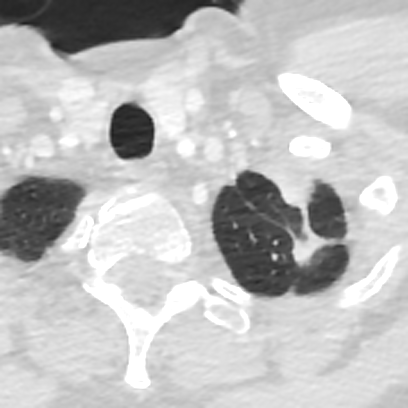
Chest CT, series of eight magnified axial images, cranial to caudal, lung window (level -500, width 1500 HU).
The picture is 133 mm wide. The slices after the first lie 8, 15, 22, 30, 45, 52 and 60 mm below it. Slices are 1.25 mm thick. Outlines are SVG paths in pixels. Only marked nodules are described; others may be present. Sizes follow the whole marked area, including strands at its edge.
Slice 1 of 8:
There is a solid mass in the lung, measuring about 36 x 17 mm. This slice passes near its upper edge. Its edge follows M255 170L277 183L284 201L301 211L307 240L295 245V259L299 266H307L328 247V242L314 234L307 220L314 184L298 177Z.
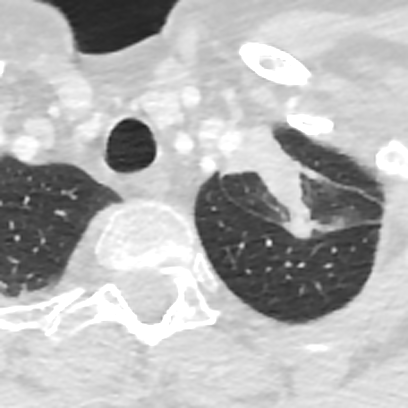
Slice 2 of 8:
The mass measures about 41 x 23 mm here. It is dense throughout, with no ground-glass part. Its edge follows M252 127L224 174L256 171L270 191L290 207L292 223L288 227L305 239L314 225L306 221L309 213L300 200V168L285 155L266 126Z.
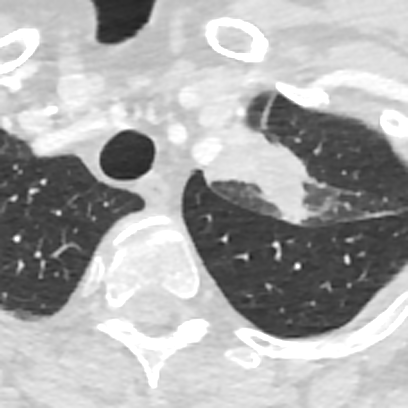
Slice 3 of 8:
About 39 x 28 mm here. Its outline runs through M235 122L224 153L206 171V179L210 183H255L267 200L283 209L287 220L304 219L307 211L301 200L306 176L298 159Z.
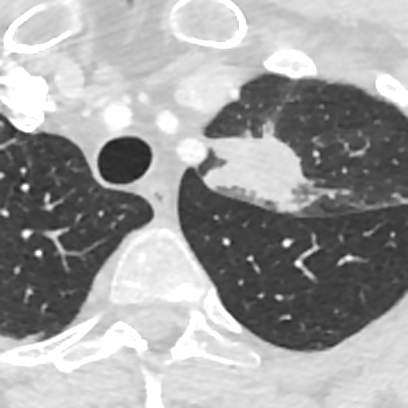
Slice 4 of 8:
At this level it is about 35 x 26 mm. Its outline runs through M211 144L229 162L206 178L211 189L245 187L285 210L296 209L289 192L304 181L298 159L282 143L265 137L256 143L239 138Z.
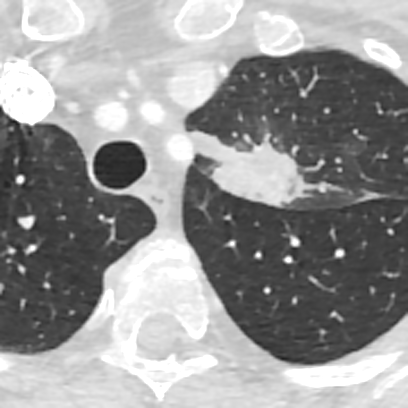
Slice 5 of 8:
At this level it is about 38 x 20 mm. Outline: M195 135L200 153L224 163L215 176L221 185L250 198L261 194L272 205L289 200V182L296 173L287 157L267 147L257 154H236Z.
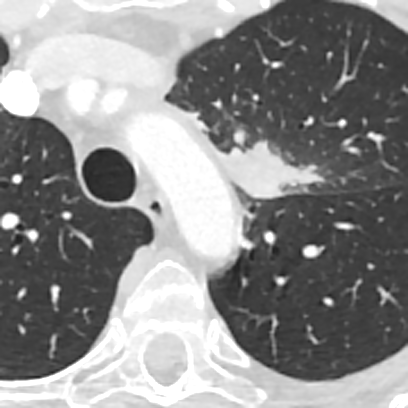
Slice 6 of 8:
About 32 x 17 mm here. Its edge follows M220 158L229 175L241 187L261 196H279L278 186L281 183L315 179L281 163L269 153L264 143L235 159Z.
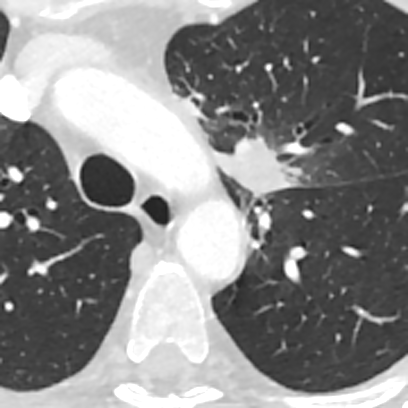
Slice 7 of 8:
At this level it is about 27 x 16 mm. It is larger on the slices above. Its outline runs through M215 156L222 171L257 194L291 184L285 180L278 162L264 143H253L242 159H228L218 154Z.
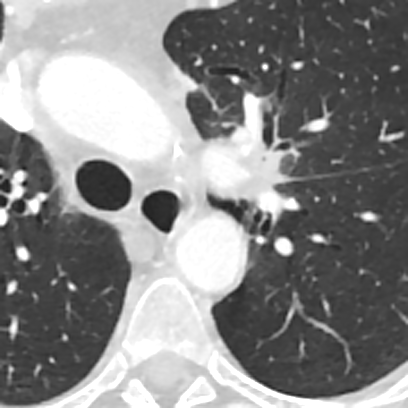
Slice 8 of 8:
The mass measures about 20 x 14 mm here. It is larger on the slices above. Its edge follows M282 155L263 147L248 154L241 162L251 170V174L236 193L255 196L269 191L278 180H282L278 171Z.
Summary: Solid mass in the lung. It measures 39 x 28 mm on its widest slice and 64 mm from top to bottom, volume about 23 mL.